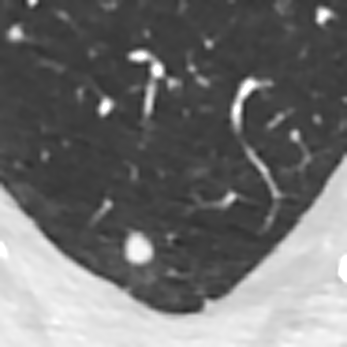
CT of the lungs, magnified axial image, lung window settings.
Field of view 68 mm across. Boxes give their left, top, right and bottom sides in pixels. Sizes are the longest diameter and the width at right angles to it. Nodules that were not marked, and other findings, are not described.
Findings: A solid nodule is seen in the lung, close to the pleura; it measures about 0.7 x 0.6 cm on this slice. It lies within left=127, top=231, right=156, bottom=264.